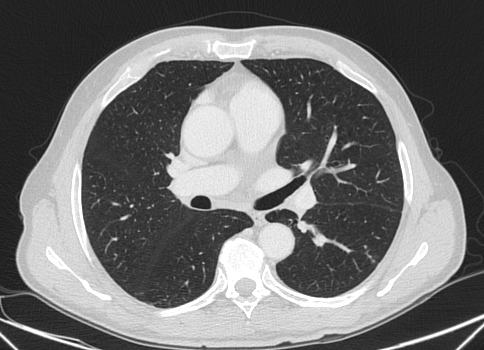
CT of the lungs, axial image, lung window (level -450, width 1500 HU).
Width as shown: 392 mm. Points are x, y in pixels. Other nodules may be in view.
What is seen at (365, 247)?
Nodule in the mid zone of the left lung, posteriorly, about 0.4 x 0.3 cm.